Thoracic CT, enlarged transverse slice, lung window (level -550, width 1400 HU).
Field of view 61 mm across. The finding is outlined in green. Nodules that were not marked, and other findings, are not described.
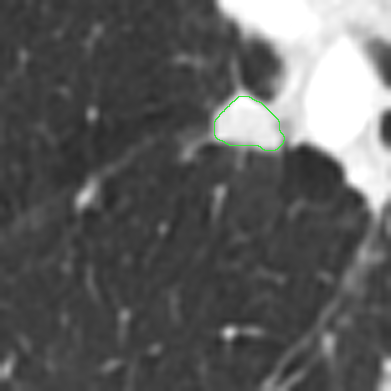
- Findings: Solid nodule in the lung, about 1.1 x 0.8 cm.